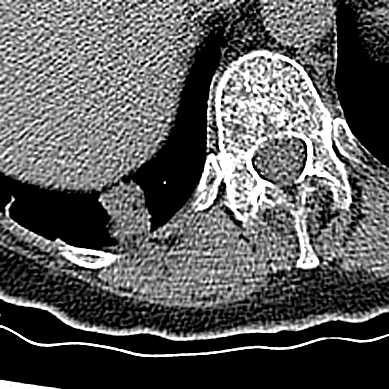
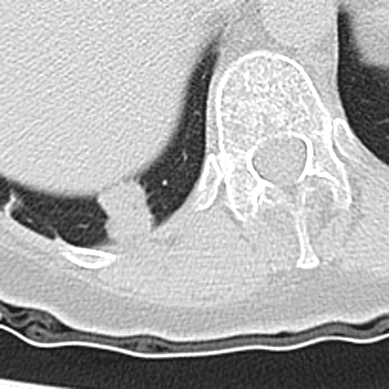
CT of the lungs, enlarged axial image, mediastinal window, then lung window.
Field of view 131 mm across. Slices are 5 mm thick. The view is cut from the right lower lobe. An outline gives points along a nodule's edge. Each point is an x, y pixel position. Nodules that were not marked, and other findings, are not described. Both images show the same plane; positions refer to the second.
Description: This slice shows a solid lung nodule of about 23 x 21 mm in the right lower lobe. It is dense throughout, with no ground-glass part. Outline: 130,178 117,181 97,196 97,204 108,213 104,229 115,242 152,232 155,225 145,190.
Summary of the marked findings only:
23 mm solid lung nodule in the right lower lobe.